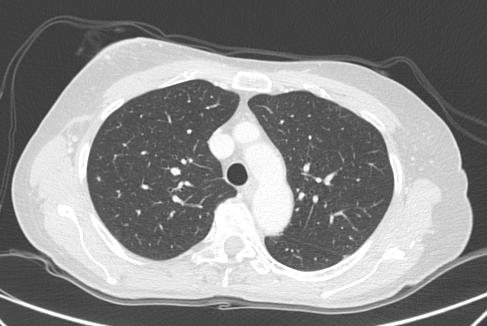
CT of the lungs, contrast-enhanced, transverse slice, lung window (level -600, width 1600 HU).
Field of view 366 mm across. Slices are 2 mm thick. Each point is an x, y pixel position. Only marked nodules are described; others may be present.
A nodule is seen in the right upper lung, peripheral; it measures about 5 x 3 mm on this slice. It lies about 8 mm from the chest wall pleura. Position: (99, 178).